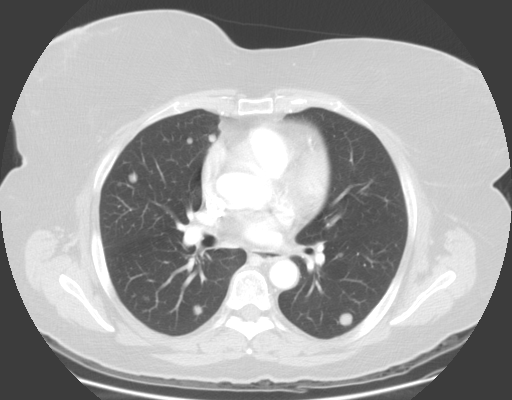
Thoracic CT, axial image, lung window settings.
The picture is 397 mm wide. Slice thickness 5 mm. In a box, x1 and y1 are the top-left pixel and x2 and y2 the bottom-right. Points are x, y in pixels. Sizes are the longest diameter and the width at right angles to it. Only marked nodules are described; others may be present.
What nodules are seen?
There are six pulmonary nodules on this slice. (1) Nodule, 8 mm, in the mid zone of the right lung, within x1=129 y1=172 x2=137 y2=182. (2) Nodule, 6 mm, in the mid zone of the right lung, anteriorly, away from the chest wall, within x1=186 y1=138 x2=193 y2=143. (3) 9 by 7 mm nodule in the right mid lung, posteriorly, within x1=192 y1=305 x2=202 y2=313. (4) Nodule, 7 mm, in the mid zone of the right lung, anteriorly, abutting the mediastinal or hilar structures, within x1=209 y1=133 x2=216 y2=142. (5) Nodule, 4 mm, in the left mid lung, at (340, 254). (6) 12 by 10 mm solid nodule in the mid zone of the left lung, posterior, peripheral, within x1=339 y1=312 x2=352 y2=324.